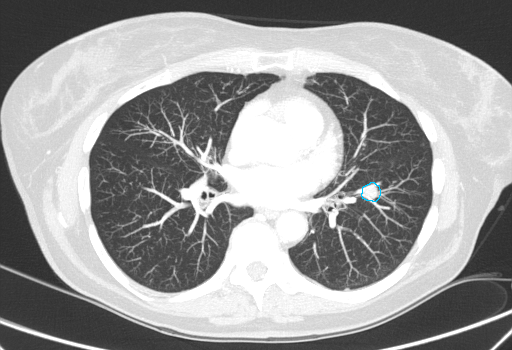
Thoracic CT with intravenous contrast, axial MIP over 10 mm, lung window settings.
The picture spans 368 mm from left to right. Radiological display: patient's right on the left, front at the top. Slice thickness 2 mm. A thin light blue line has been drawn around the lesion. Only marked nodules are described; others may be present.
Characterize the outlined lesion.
There is a solid nodule in the left lung, measuring about 13 x 12 mm.